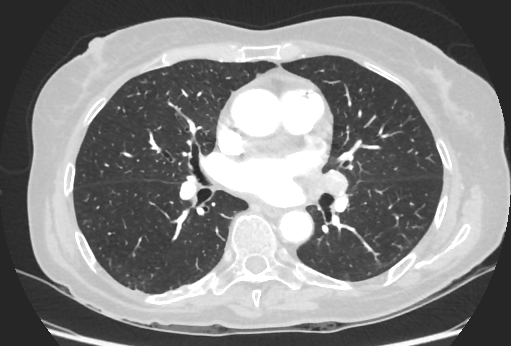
CT of the chest, axial image, lung window settings.
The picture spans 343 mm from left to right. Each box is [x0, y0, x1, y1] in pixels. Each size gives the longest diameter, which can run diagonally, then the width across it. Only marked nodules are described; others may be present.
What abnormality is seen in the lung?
Solid lesion in the mid zone of the left lung, about 18 x 12 mm.
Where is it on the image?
Location on the image: [320, 173, 346, 194].